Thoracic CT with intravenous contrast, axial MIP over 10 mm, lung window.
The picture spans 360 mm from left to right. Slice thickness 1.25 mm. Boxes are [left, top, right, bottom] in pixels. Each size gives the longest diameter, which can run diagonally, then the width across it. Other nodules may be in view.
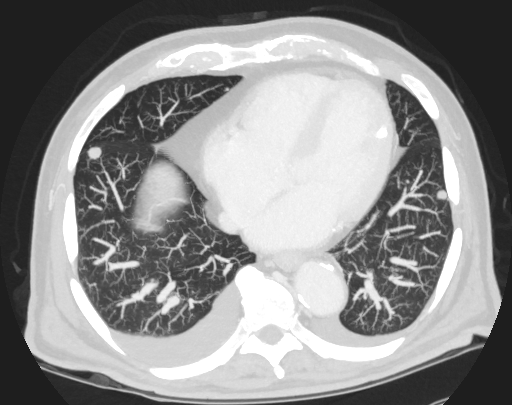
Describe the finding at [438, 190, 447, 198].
Lung nodule in the left lower zone, about 0.6 x 0.6 cm.
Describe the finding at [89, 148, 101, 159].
Solid lung nodule in the right lower zone, about 1.0 x 0.8 cm.